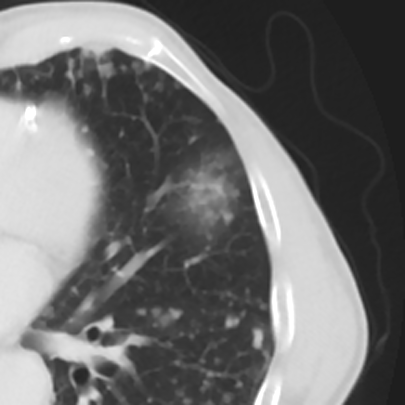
Chest CT, magnified axial slice, lung window settings.
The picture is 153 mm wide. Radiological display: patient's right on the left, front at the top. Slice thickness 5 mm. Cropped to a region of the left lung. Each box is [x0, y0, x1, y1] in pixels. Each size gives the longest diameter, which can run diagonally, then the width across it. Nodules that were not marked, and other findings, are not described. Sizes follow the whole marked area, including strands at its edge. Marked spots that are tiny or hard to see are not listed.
Description: At least eight lesions are seen on this slice. (1) Nodule, 4 mm, in the left lung, within [85, 85, 94, 94]. (2) 26 x 14 mm irregular nodule or cluster of touching nodules in the left lung, against the costal pleura, within [85, 48, 151, 82]. (3) 5 mm nodule in the left lung, subpleural, within [141, 91, 149, 103]. (4) 5 mm nodule in the left lung, subpleural, within [152, 84, 164, 94]. (5) 13 x 9 mm nodule in the left lung, surrounded by aerated lung, within [150, 307, 184, 330]. (6) 34 x 26 mm lung mass in the left lung, against the costal pleura, within [175, 152, 237, 240]. (7) Nodule, 9 x 5 mm, in the left lung, within [225, 316, 247, 328]. (8) 10 x 6 mm nodule in the left lung, within [253, 327, 263, 350].
Impression: Multiple pulmonary lesions, up to 34 mm here.